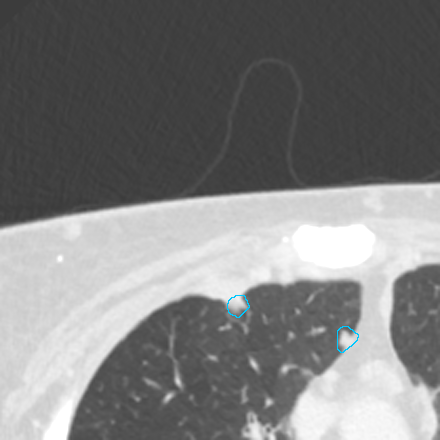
CT of the lungs, targeted axial image, lung window (level -600, width 1600 HU).
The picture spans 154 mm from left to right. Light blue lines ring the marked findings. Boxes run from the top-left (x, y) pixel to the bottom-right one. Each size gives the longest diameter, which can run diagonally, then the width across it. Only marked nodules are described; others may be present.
Findings: This slice shows two pulmonary nodules. (1) 0.7 x 0.6 cm solid nodule, within (229, 297) to (247, 315). (2) 0.7 x 0.6 cm nodule, within (339, 328) to (356, 350).
Conclusion: Multiple pulmonary nodules, up to 0.7 cm here.